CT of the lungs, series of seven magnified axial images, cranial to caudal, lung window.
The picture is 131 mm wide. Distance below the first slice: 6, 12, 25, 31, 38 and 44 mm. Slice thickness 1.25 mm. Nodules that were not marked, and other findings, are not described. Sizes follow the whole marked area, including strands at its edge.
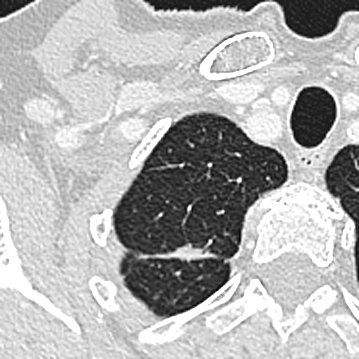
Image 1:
Elongated opacity in the lung, about 25 by 7 mm.
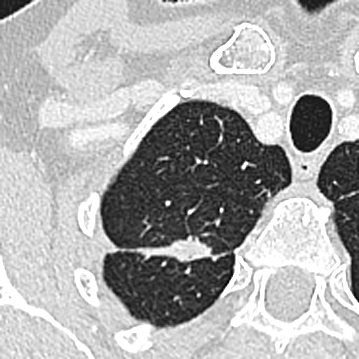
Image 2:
About 27 by 9 mm here.
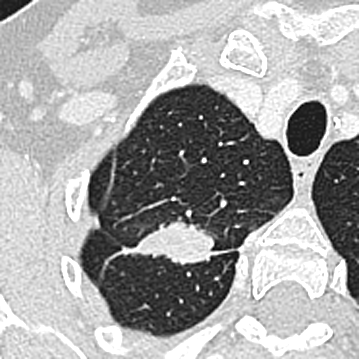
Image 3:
About 40 by 15 mm here.
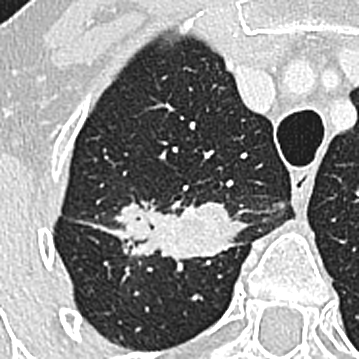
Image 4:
At this level it is about 50 by 23 mm.
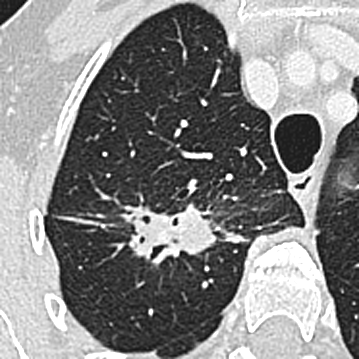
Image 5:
It measures about 36 by 26 mm on this slice.
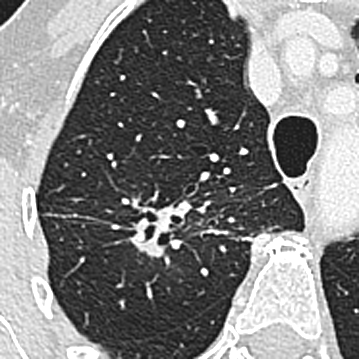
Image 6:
It measures about 25 by 16 mm on this slice.
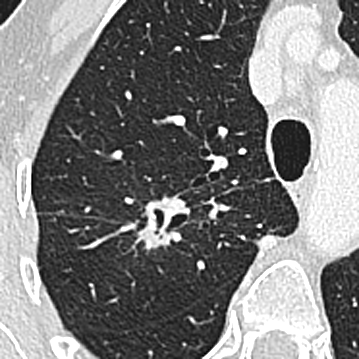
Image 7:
At this level it is about 14 by 9 mm.
Conclusion: Solid mass in the lung, up to 50 mm on these images. A lung mass over 3 cm is treated as cancer until proven otherwise and usually needs PET/CT and tissue sampling.